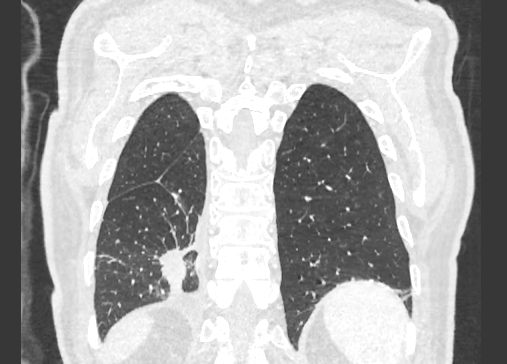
CT of the chest, contrast-enhanced, coronal reformatted image, lung window.
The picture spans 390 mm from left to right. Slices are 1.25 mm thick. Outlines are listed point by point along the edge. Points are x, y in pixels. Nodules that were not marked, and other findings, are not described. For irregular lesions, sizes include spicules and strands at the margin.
- Findings: There is an irregularly shaped solid mass in the right lower lobe, measuring about 41 by 26 mm.
- Position: 207,245 196,241 187,249 171,250 161,257 164,265 163,273 172,285 180,285 184,275 183,255 197,254 200,259 206,255.